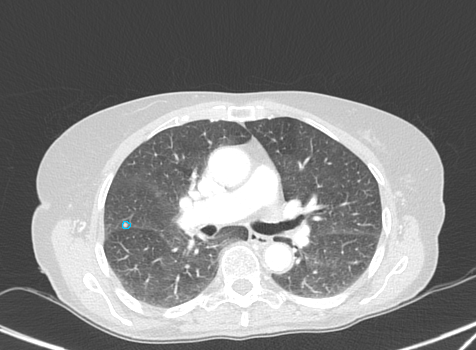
CT of the chest, contrast-enhanced, axial slice, lung window (level -600, width 1600 HU).
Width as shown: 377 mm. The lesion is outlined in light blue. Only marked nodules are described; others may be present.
There is a nodule in the right mid zone, measuring about 0.5 x 0.5 cm.